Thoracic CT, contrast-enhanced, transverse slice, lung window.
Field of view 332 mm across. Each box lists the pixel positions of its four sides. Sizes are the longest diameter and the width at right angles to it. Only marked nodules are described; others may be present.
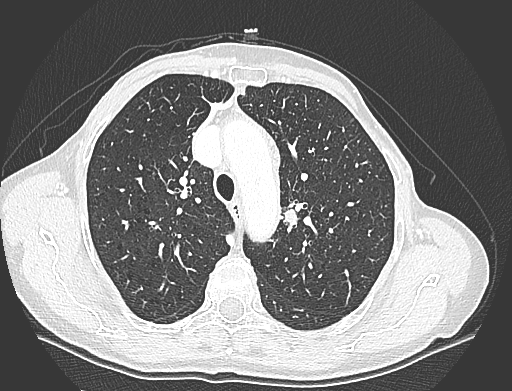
This slice shows a solid nodule of about 1.1 x 0.8 cm in the left upper lobe. It lies within left=286, top=210, right=297, bottom=226.